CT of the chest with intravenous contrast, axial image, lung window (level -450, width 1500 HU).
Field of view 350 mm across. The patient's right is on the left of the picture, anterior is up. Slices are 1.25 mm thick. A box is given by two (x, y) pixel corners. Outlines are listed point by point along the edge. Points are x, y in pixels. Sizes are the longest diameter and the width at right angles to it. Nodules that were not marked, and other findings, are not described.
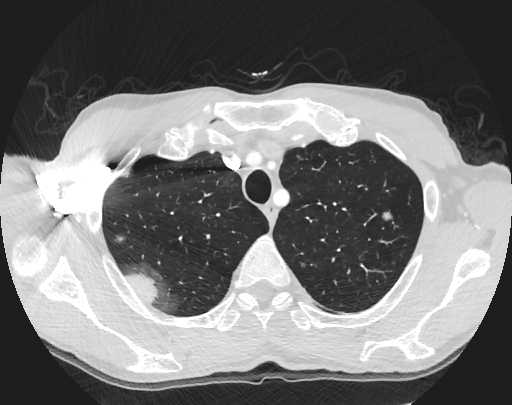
Description: This slice shows four pulmonary nodules. (1) 0.6 x 0.5 cm nodule in the right upper lung, peripheral, within (116, 236)-(124, 242). (2) Nodule, 1.2 x 0.5 cm, in the upper zone of the right lung, anteriorly, outline (132, 165) (119, 177) (127, 177) (130, 172) (130, 169) (132, 168). (3) Part-solid nodule, 2.9 x 1.4 cm, in the right upper lung, posterior, within (124, 273)-(155, 306). (4) Nodule, 0.9 x 0.8 cm, in the upper zone of the left lung, away from the chest wall, within (382, 211)-(393, 221).
Impression: Four pulmonary nodules in both lungs, the largest 2.9 cm on this slice.